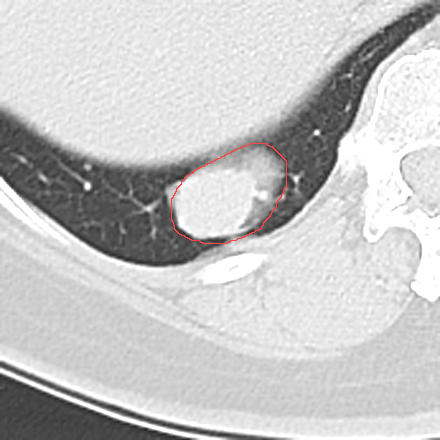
Thoracic CT, enlarged axial image, lung window.
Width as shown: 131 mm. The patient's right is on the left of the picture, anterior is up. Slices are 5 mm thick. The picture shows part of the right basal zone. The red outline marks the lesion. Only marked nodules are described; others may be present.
On this image: Solid mass in the right basal zone, peripheral, about 38 x 24 mm. It is of uniform soft-tissue density and hides the vessels within it.
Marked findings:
38 mm solid mass in the basal zone of the right lung.